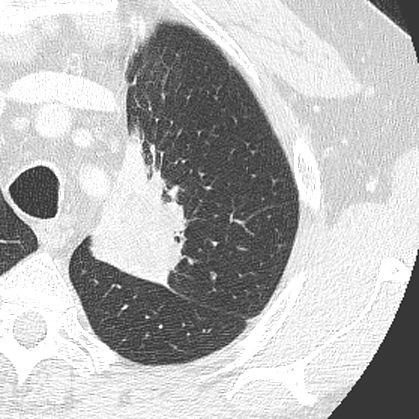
CT of the chest, transverse slice, magnified, lung window.
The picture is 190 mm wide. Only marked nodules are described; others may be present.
- Findings: There is a solid mass in the lung, against the mediastinum or hilum, measuring about 7.0 x 4.4 cm.
- Impression: Solid mass in the lung, 7.0 cm.